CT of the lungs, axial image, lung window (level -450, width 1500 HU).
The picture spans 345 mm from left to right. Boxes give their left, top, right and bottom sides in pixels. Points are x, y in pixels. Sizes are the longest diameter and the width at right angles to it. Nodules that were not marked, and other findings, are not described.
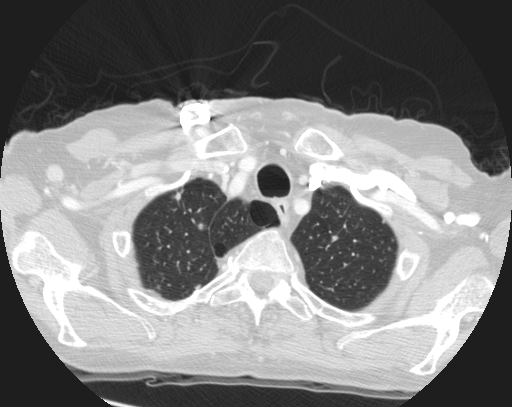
Three nodules are seen on this slice. (1) Nodule, 0.5 x 0.4 cm, in the right upper lung, anterior, at (178, 195). (2) Nodule, 0.4 x 0.4 cm, in the upper zone of the right lung, at (201, 225). (3) 0.6 x 0.4 cm nodule in the upper zone of the left lung, surrounded by aerated lung, within left=331, top=235, right=338, bottom=241.